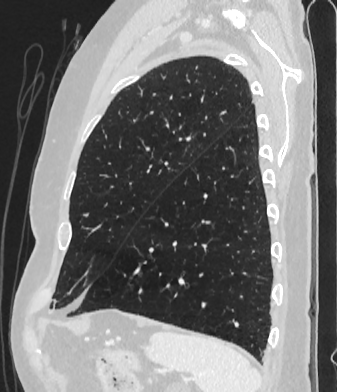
Thoracic CT, contrast-enhanced, sagittal reformat, lung window settings.
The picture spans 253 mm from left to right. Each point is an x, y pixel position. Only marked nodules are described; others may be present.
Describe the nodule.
This plane shows a nodule of about 0.4 x 0.3 cm in the lung, anteriorly.
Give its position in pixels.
Position: (85, 214).